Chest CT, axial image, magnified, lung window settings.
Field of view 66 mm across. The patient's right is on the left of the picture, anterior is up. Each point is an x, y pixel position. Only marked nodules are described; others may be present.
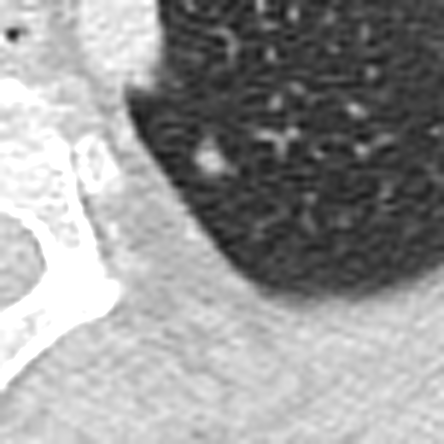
FINDINGS: This slice shows a nodule of about 7 by 5 mm in the lung. Location on the image: (209, 154).
Conclusion: Nodule in the lung, 6 mm in average diameter.